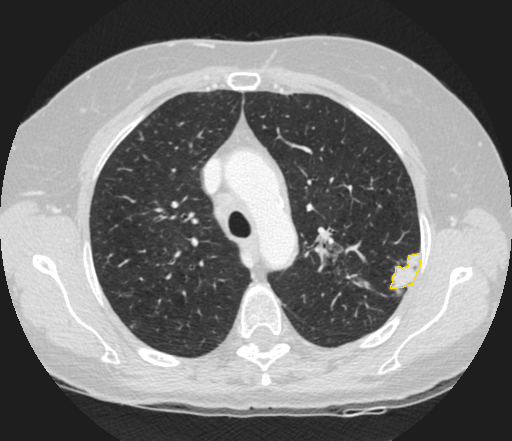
Thoracic CT, contrast-enhanced, transverse slice, lung window (level -450, width 1500 HU).
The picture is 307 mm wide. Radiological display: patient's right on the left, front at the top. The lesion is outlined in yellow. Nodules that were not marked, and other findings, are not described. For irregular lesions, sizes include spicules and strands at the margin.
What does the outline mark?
An irregular nodule or cluster of touching nodules is seen in the left upper lung, posteriorly, in contact with the chest wall pleura; it measures about 27 x 13 mm on this slice.
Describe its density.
It is of uniform soft-tissue density and hides the vessels within it.